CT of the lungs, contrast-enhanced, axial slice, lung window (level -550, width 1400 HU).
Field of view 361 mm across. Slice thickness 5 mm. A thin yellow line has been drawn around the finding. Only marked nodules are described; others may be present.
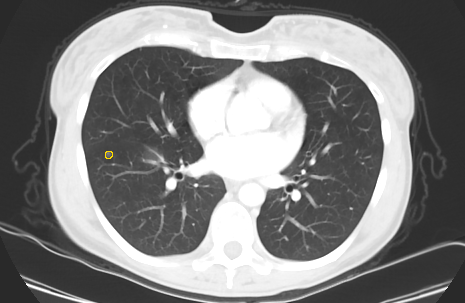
Findings: Nodule in the right lung, away from the chest wall, about 5 mm.
Impression: 5 mm nodule in the right lung.